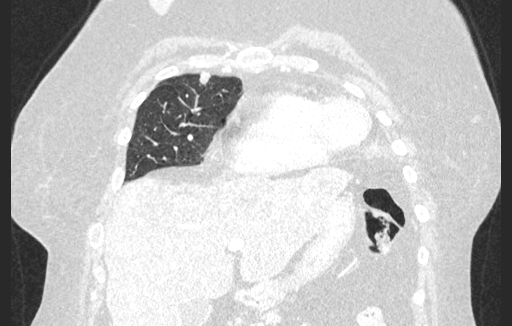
CT of the chest with intravenous contrast, coronal reconstruction, lung window settings.
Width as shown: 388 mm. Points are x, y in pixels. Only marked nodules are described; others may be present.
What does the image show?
Solid nodule in the lung, about 1.0 x 0.8 cm.
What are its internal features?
It is dense throughout, with no ground-glass part.
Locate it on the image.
Position: (204, 78).